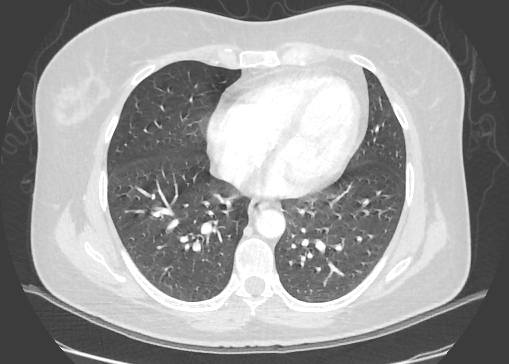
CT of the chest, contrast-enhanced, series of six axial images, cranial to caudal, lung window.
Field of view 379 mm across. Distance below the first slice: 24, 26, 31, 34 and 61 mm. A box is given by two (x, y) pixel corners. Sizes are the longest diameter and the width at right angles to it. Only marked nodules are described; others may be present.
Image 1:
No nodule is marked on this slice.
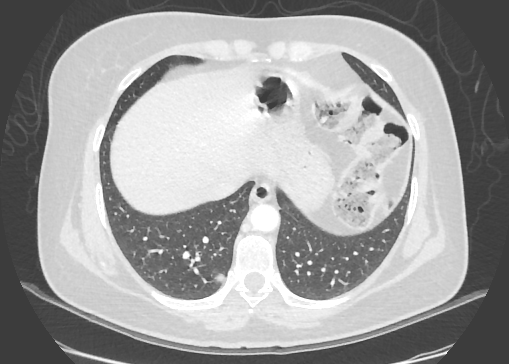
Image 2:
A solid nodule is seen in the right lower lobe, posterior; it measures about 9 x 6 mm on this slice. This slice passes near its upper edge. Its bounding box is (214, 274)-(226, 282).
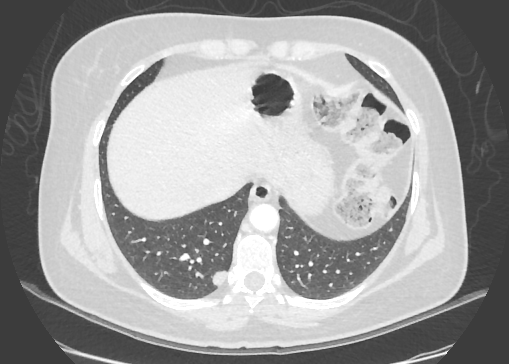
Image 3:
The nodule measures about 13 x 9 mm here. Location on the image: (212, 272)-(227, 286).
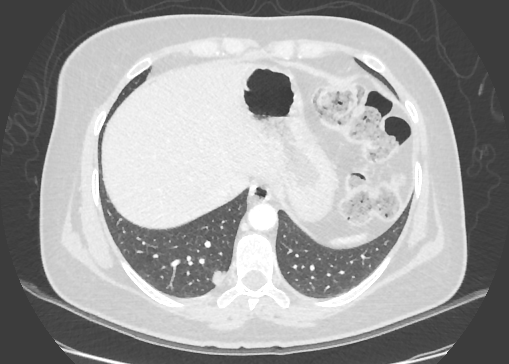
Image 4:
At this level it is about 12 x 9 mm. It is dense throughout, with no ground-glass part. Its bounding box is (213, 271)-(226, 284).
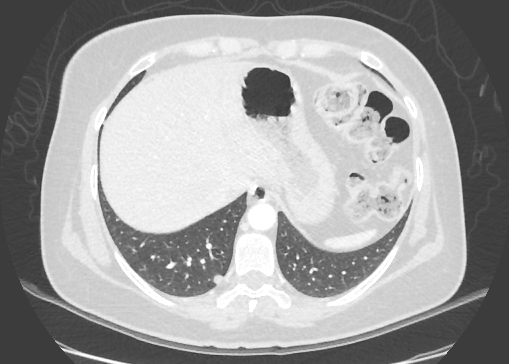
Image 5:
At this level it is about 8 x 6 mm. It is larger on the slices above. Location on the image: (215, 275)-(223, 284).
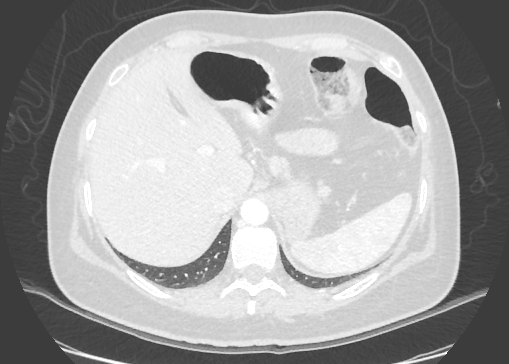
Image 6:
No nodule is marked on this slice.
Conclusion: Solid nodule in the right lower lobe, up to 13 mm on these images.